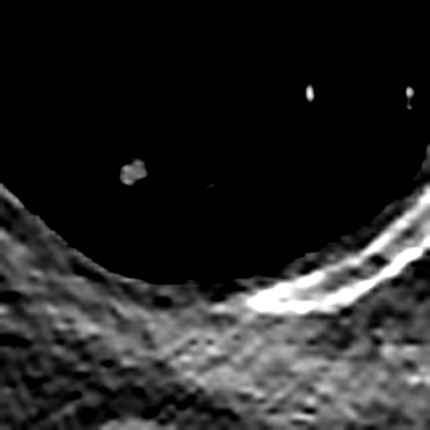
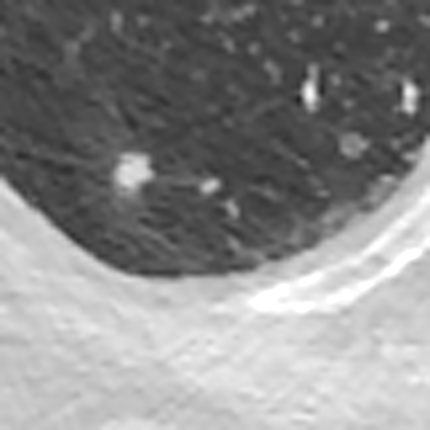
CT of the chest, multiplanar views of a nodule.
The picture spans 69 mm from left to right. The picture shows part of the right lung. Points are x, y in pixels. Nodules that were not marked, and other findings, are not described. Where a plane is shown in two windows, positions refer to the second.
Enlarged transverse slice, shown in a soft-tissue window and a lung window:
There is a nodule in the right lung, measuring about 0.5 x 0.4 cm. Location on the image: (137, 174).
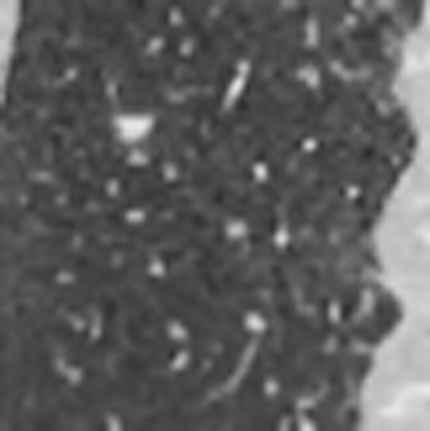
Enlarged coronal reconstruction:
A nodule is seen in the right lung; it measures about 0.4 x 0.3 cm on this plane. Location on the image: (137, 127).
Conclusion: Nodule in the right lung, up to 0.5 cm on these images.